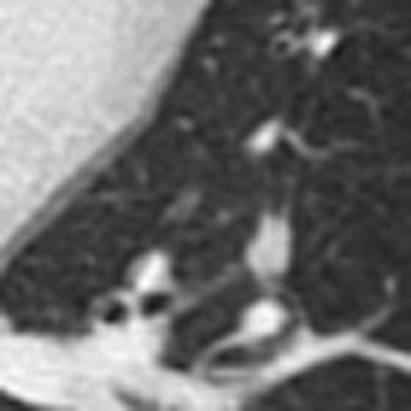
CT of the chest, series of three magnified axial images, cranial to caudal, lung window (level -450, width 1500 HU).
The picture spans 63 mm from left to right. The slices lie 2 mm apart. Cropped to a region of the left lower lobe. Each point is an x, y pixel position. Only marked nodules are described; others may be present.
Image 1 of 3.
There is an oval solid pulmonary nodule in the left lower lobe, away from the chest wall, measuring about 11 x 7 mm.
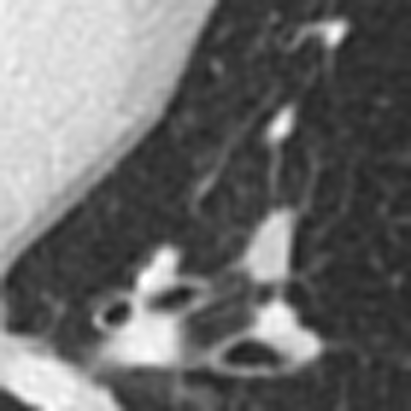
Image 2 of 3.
Ovoid solid pulmonary nodule in the left lower lobe, away from the chest wall, about 12 x 8 mm. It is of uniform soft-tissue density and hides the vessels within it.
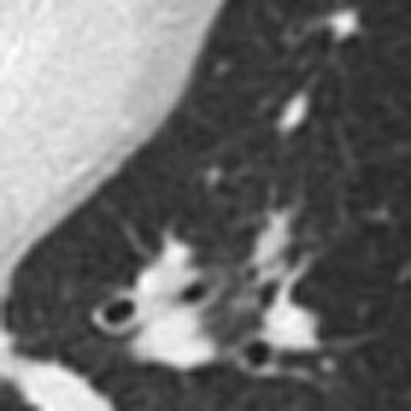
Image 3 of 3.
A solid pulmonary nodule is seen in the left lower lobe; it measures about 9 x 5 mm on this slice. It lies at (278, 241).
Summary: Solid pulmonary nodule in the left lower lobe, up to 12 mm on these images.